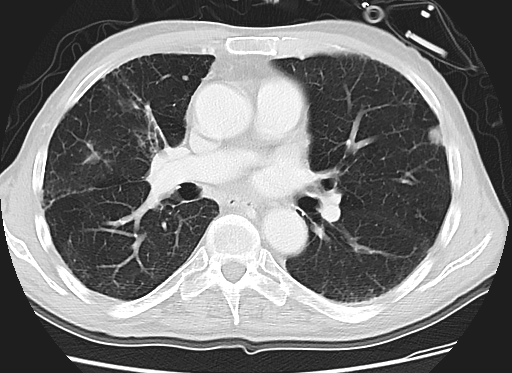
Chest CT, axial slice, lung window.
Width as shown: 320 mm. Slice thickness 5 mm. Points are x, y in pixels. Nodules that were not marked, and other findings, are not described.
- Findings: There are three pulmonary nodules on this slice. (1) 8 x 6 mm lung nodule in the mid zone of the right lung, away from the chest wall, at (95, 156). (2) 5 mm lung nodule in the right mid lung, anterior, at (185, 77). (3) 15 x 9 mm lung nodule in the left mid zone, abutting the pleura, at (435, 137).